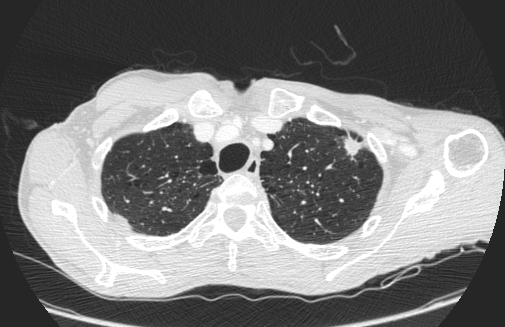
CT of the lungs with intravenous contrast, an overview slice, then enlarged views.
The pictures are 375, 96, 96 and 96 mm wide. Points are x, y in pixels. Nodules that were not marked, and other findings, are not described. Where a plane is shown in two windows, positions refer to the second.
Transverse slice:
A solid nodule is seen in the left upper lobe, anteriorly; it measures about 19 x 16 mm on this slice. It lies at (352, 147).
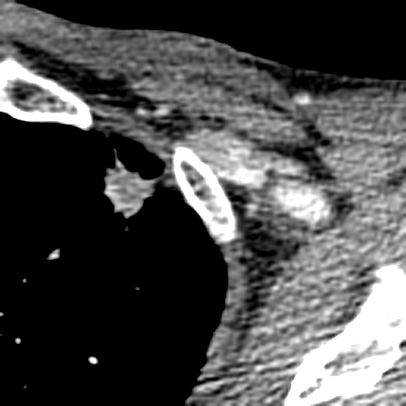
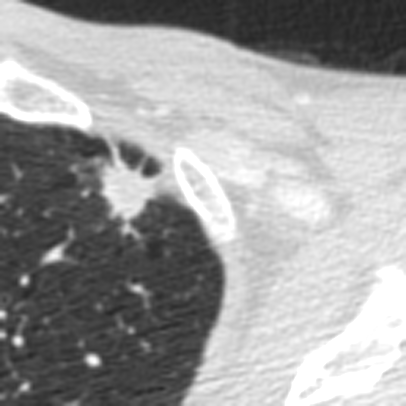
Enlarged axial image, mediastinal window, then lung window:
The nodule measures about 19 x 16 mm here.
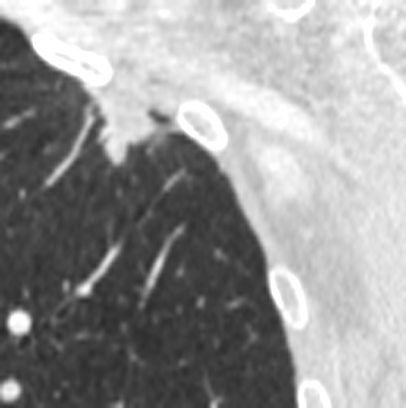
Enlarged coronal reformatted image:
The nodule measures about 20 x 16 mm here.
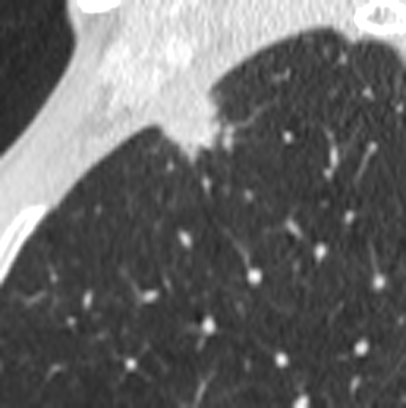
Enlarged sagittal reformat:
At this level it is about 18 x 15 mm.
Impression: Solid nodule in the left upper lobe. It has a volume of about 1.8 mL and a craniocaudal extent of 18 mm.